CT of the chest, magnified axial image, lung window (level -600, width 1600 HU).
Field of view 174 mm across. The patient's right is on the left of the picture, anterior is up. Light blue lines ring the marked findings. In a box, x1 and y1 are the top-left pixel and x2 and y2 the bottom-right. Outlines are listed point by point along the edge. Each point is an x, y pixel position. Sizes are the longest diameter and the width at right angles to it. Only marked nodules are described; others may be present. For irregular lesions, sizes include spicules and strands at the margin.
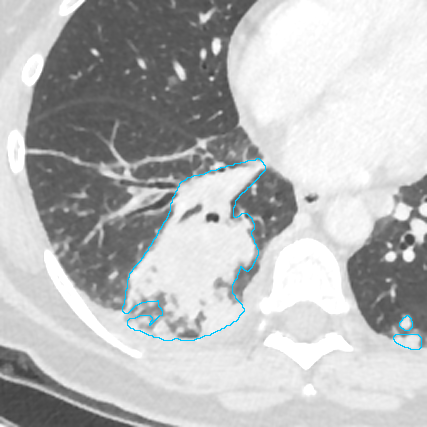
This slice shows at least three lesions. (1) 86 x 51 mm group of merging nodules or irregular mass, outline 258,160 181,184 131,274 124,307 159,298 164,316 131,326 193,338 242,309 230,284 256,250 250,219 234,219 231,207 263,169. (2) 5 mm nodule, within x1=401 y1=317 x2=410 y2=328. (3) 11 x 5 mm nodule, against the costal pleura, outline 395,337 397,341 405,345 419,346 417,336.